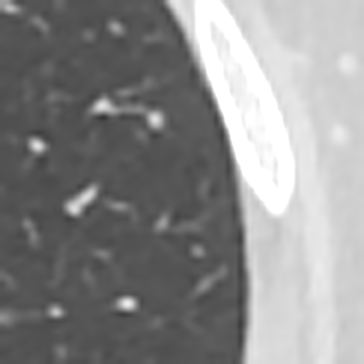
CT of the chest, axial image, magnified, lung window (level -600, width 1600 HU).
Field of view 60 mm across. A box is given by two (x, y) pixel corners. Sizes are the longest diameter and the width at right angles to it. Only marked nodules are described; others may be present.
A nodule is seen in the lung; it measures about 0.3 x 0.3 cm on this slice. Position: (151, 114)-(166, 130).